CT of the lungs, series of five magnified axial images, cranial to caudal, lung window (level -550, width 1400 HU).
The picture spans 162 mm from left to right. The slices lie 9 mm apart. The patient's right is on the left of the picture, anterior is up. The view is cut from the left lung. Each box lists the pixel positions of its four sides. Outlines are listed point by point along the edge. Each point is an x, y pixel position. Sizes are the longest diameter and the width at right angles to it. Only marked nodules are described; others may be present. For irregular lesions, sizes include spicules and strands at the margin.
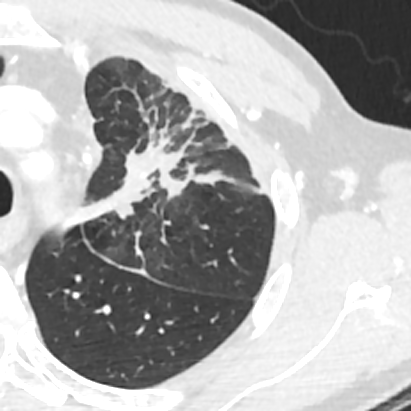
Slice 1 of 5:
Solid mass in the left lung, about 57 by 23 mm. Position: left=61, top=138, right=192, bottom=228.
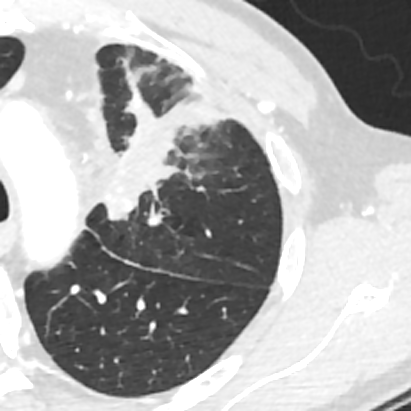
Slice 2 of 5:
This slice shows an irregular solid mass of about 62 by 46 mm in the left lung. It is dense throughout, with no ground-glass part. Its edge follows (230, 118) (206, 103) (182, 100) (159, 119) (127, 68) (133, 97) (125, 112) (137, 128) (109, 181) (107, 217) (125, 221) (157, 179) (177, 171) (164, 157) (180, 129).
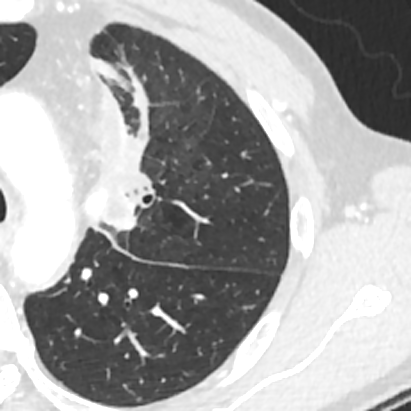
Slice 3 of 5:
Irregular solid mass in the left lung, about 67 by 30 mm. Location on the image: left=93, top=60, right=154, bottom=227.
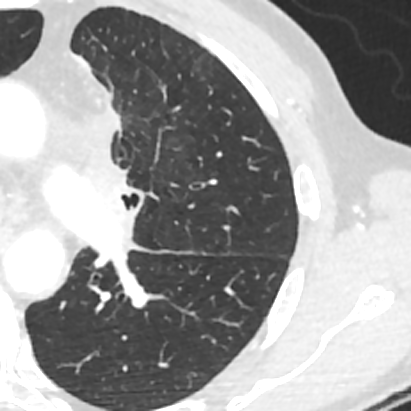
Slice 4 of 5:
A band-like opacity is seen in the left lung; it measures about 56 by 15 mm on this slice. Its edge follows (108, 106) (98, 116) (89, 173) (122, 227) (127, 247) (132, 215) (120, 195) (130, 190) (125, 171) (111, 153) (109, 138) (120, 127) (120, 118).
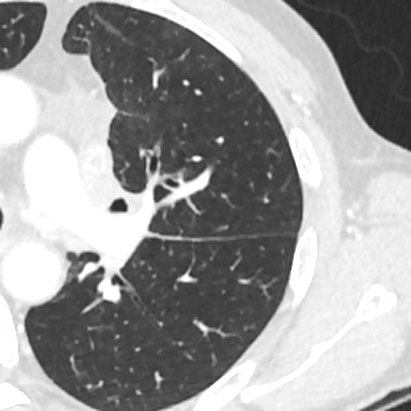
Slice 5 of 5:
Solid mass in the left lung, about 38 by 22 mm. Outline: (107, 120) (103, 129) (80, 152) (80, 182) (92, 204) (103, 212) (118, 200) (123, 200) (129, 211) (135, 211) (143, 196) (125, 194) (118, 187) (106, 146).
Conclusion: Solid mass in the left lung, up to 67 mm on these images.